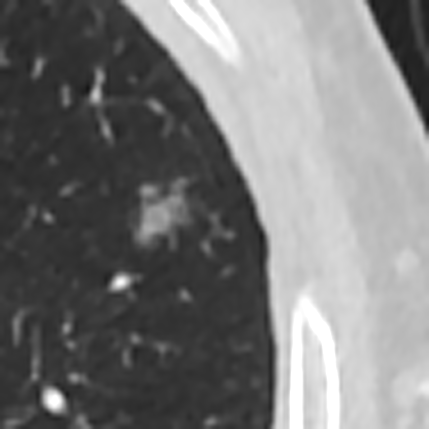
Chest CT, axial slice, magnified, lung window.
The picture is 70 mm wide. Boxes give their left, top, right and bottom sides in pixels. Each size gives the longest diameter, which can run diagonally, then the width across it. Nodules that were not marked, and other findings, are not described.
This slice shows a nodule of about 0.7 x 0.5 cm in the lung. It lies within left=146, top=196, right=182, bottom=235.